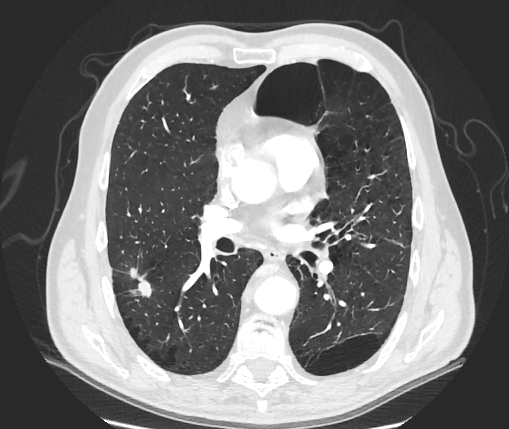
Chest CT, contrast-enhanced, an overview slice, then enlarged views.
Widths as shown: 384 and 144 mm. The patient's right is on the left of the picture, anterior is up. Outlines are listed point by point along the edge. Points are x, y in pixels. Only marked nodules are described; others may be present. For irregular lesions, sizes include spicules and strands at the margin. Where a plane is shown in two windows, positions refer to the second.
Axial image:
A cluster of touching nodules or irregular nodule is seen in the mid zone of the right lung; it measures about 27 by 16 mm on this slice. Outline: 131,268 132,278 135,278 140,282 137,289 130,291 134,295 137,295 135,291 138,290 142,296 149,298 151,295 151,285 139,275 137,269.
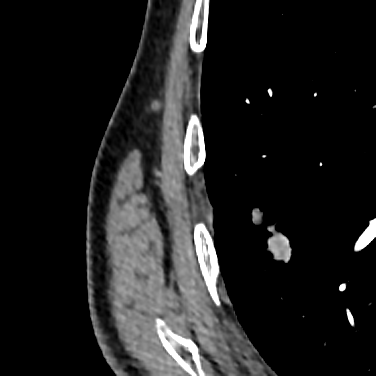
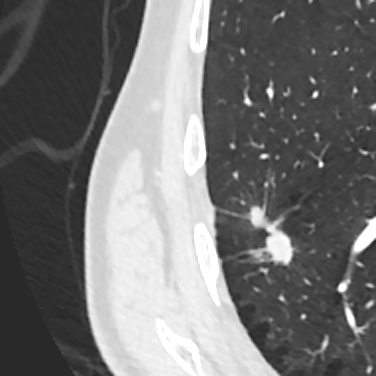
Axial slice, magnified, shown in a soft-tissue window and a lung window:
Cluster of touching nodules or irregular nodule in the right mid lung, about 27 by 16 mm. It is of soft-tissue attenuation, about 10 HU. Outline: 252,207 254,227 269,235 266,246 251,253 263,261 262,252 266,251 275,263 289,266 292,240 269,221 264,209.
Summary: Solid pulmonary nodule in the right mid lung, up to 27 mm on these images.